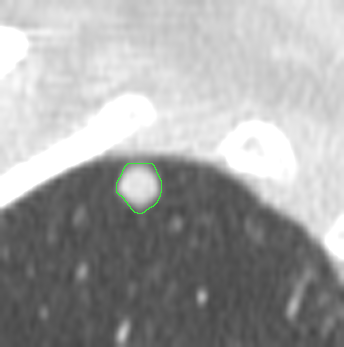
Thoracic CT, magnified sagittal reformatted image, lung window (level -600, width 1600 HU).
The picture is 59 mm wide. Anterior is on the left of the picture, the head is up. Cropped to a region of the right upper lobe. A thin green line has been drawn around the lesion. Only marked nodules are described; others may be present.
There is a solid pulmonary nodule in the right upper lobe, measuring about 8 mm.